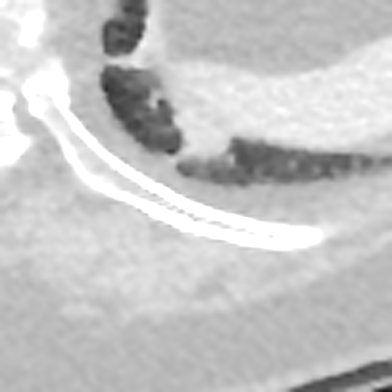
CT of the chest, transverse slice, magnified, lung window settings.
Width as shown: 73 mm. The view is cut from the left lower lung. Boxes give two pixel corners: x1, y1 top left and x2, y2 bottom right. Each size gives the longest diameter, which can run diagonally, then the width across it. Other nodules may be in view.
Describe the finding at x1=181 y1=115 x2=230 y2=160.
Solid nodule in the lower zone of the left lung, about 1.1 x 0.9 cm. It is of uniform soft-tissue density and hides the vessels within it.